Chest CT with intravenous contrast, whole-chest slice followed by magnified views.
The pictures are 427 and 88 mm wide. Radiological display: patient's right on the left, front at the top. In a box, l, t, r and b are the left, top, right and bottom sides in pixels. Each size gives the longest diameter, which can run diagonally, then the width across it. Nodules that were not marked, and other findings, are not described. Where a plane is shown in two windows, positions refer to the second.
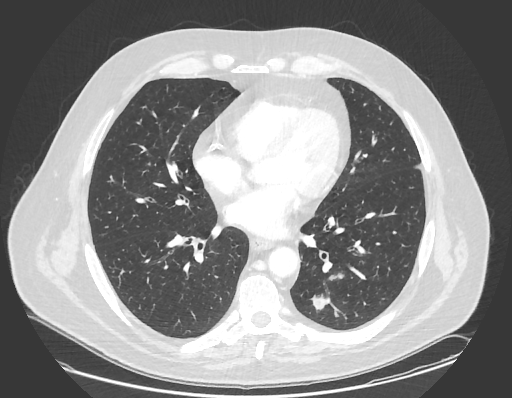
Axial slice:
At least two nodules are seen on this slice. (1) Solid nodule, 1.6 x 1.3 cm, in the left lung, posterior, away from the chest wall, within l=311, t=294, r=329, b=309. (2) 1.2 x 0.6 cm irregular nodule or cluster of touching nodules in the lower zone of the left lung, posteriorly, within l=329, t=273, r=343, b=280.
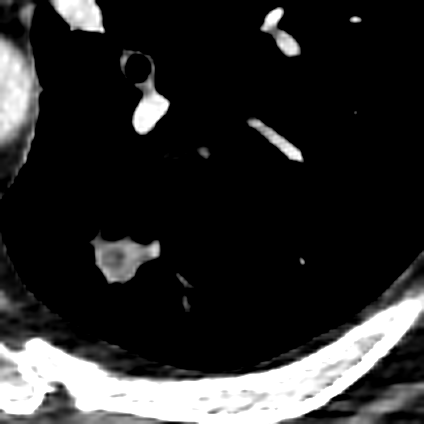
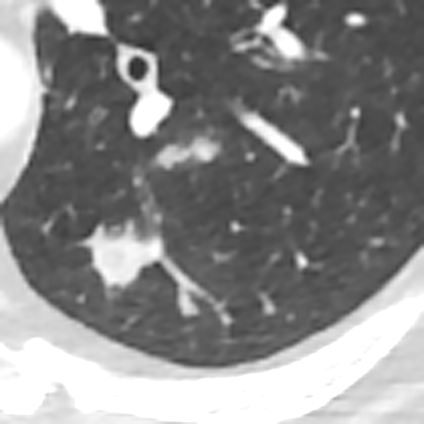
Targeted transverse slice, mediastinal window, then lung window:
Two nodules are seen on this slice. (1) 1.6 x 1.3 cm solid nodule in the left lung, surrounded by aerated lung, within l=85, t=222, r=161, b=286. (2) Solid nodule, 1.2 x 0.6 cm, in the left lung, within l=158, t=138, r=216, b=169.
Conclusion: These slices show multiple nodules in the left lung.